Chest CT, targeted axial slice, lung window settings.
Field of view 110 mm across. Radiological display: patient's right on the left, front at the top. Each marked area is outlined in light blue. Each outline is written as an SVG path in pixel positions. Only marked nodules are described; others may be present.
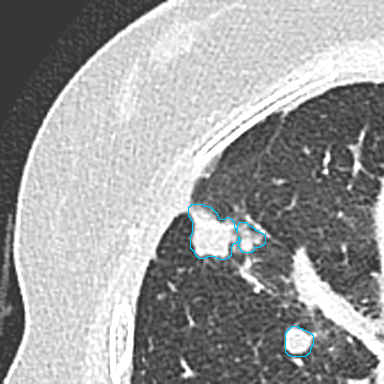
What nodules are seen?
There are three pulmonary nodules on this slice. (1) Solid nodule, 18 x 14 mm, outline M192 206V247L199 256H227L230 244L236 240L231 221H219L210 209Z. (2) 8 mm solid nodule, outline M240 224L243 250H250L263 242L262 235Z. (3) Nodule, 8 mm, surrounded by aerated lung, outline M292 328L287 333V351L291 354L306 353L311 336Z.